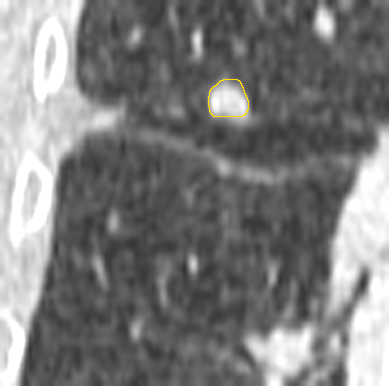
Thoracic CT, coronal reconstruction, magnified, lung window settings.
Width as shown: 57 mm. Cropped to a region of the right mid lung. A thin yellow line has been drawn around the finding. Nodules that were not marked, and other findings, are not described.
This plane shows a solid lung nodule of about 6 mm in the right mid lung. It is dense throughout, with no ground-glass part.